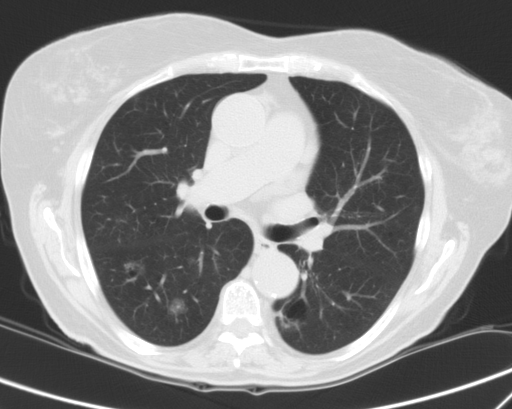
Chest CT without contrast, axial image, lung window (level -550, width 1400 HU).
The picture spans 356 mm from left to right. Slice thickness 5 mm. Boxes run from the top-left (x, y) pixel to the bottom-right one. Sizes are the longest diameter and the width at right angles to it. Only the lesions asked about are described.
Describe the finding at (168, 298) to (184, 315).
Round pulmonary nodule in the right mid lung, posteriorly, surrounded by aerated lung, about 1.3 x 1.2 cm.